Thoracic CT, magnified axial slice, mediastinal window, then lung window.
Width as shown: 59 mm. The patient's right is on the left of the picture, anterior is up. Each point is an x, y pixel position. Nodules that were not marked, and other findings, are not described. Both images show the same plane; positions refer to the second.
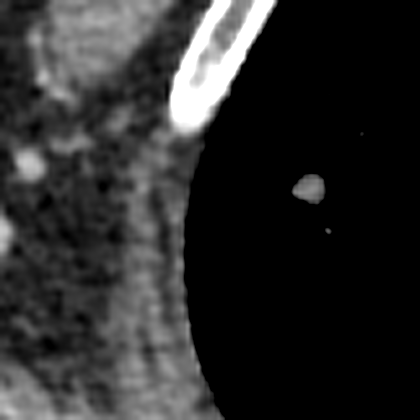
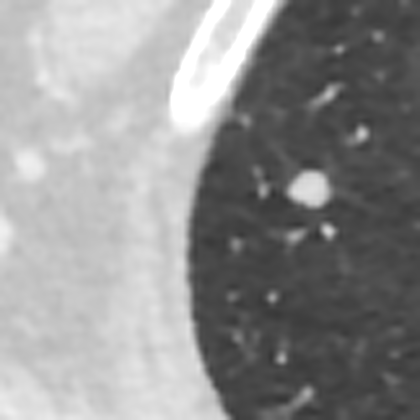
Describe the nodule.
Solid nodule in the lung, about 6 mm.
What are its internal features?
It is of uniform soft-tissue density and hides the vessels within it.
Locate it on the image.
It lies at (313, 188).